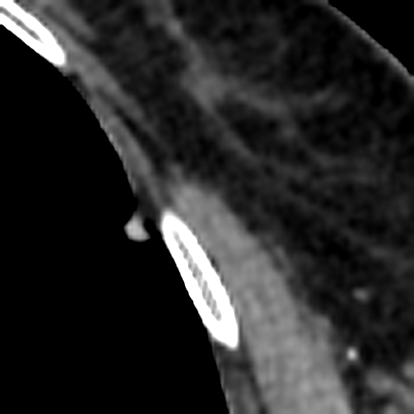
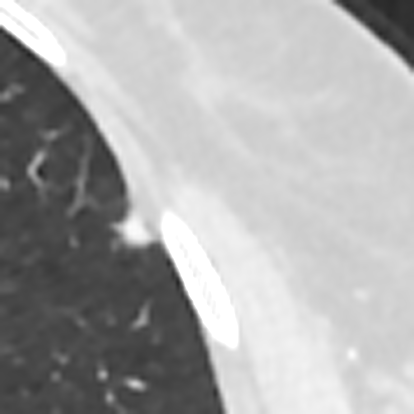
Chest CT, magnified axial image, mediastinal window, then lung window.
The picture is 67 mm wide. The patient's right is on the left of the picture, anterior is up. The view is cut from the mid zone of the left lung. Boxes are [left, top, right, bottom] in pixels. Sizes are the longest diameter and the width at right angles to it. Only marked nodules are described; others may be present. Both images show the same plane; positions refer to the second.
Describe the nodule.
There is a solid nodule in the left mid lung, against the costal pleura, measuring about 6 mm.
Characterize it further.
It is of uniform soft-tissue density and hides the vessels within it.
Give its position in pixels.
Position: [118, 210, 155, 250].